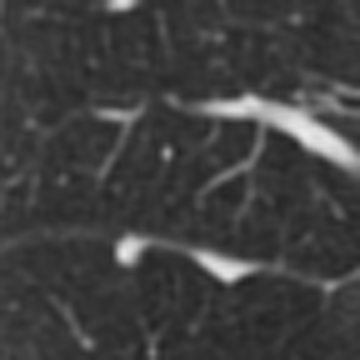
CT of the lungs, magnified transverse slice, lung window settings.
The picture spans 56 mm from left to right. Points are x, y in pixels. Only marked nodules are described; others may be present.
Description: A nodule is seen in the lung, away from the chest wall; it measures about 5 mm on this slice. It lies at (125, 251).